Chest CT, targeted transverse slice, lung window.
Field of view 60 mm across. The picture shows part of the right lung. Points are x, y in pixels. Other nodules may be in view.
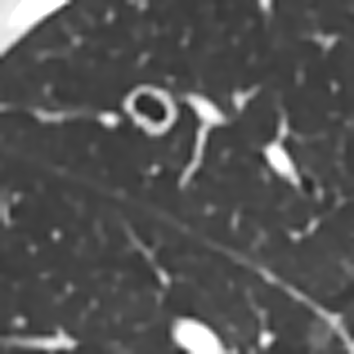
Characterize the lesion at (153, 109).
Round cavitary or cystic lesion in the right lung, surrounded by aerated lung, about 1.0 x 0.9 cm.